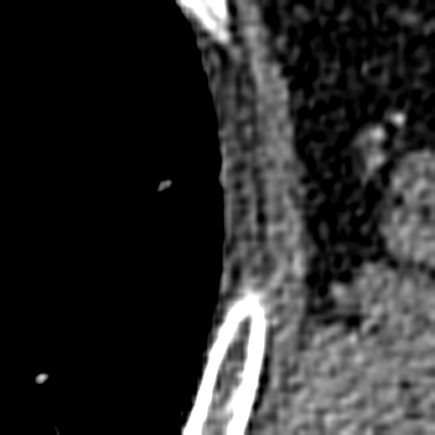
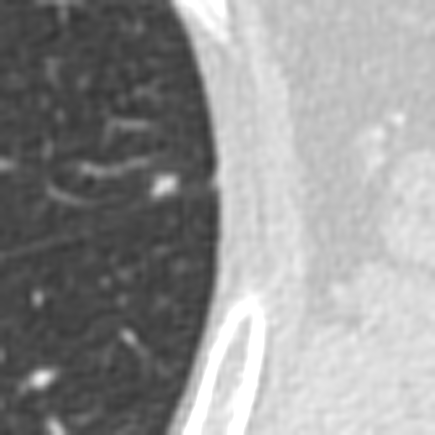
Chest CT, targeted axial image, shown in a soft-tissue window and a lung window.
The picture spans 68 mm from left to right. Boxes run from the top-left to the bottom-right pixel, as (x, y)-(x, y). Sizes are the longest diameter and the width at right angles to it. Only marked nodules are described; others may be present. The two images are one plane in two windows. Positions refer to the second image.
Findings: There is a nodule in the lung, peripheral, measuring about 5 mm. Distance to the pleura is about 7 mm. Position: (149, 178)-(177, 203).
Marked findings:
Nodule in the lung, 4 mm in average diameter.